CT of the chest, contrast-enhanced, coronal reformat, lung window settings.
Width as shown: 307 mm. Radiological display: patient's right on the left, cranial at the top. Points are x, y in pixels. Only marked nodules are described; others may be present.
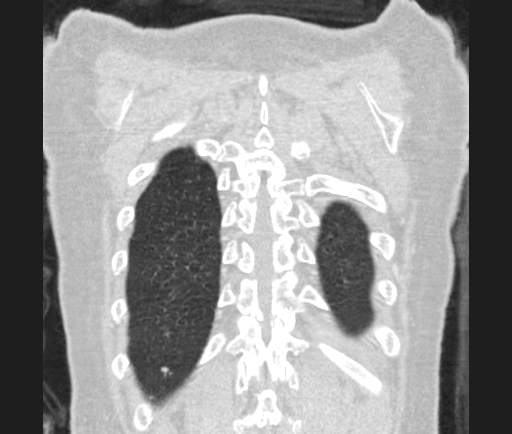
Description: This plane shows a nodule of about 0.4 x 0.3 cm in the right lower lobe. It lies at (164, 369).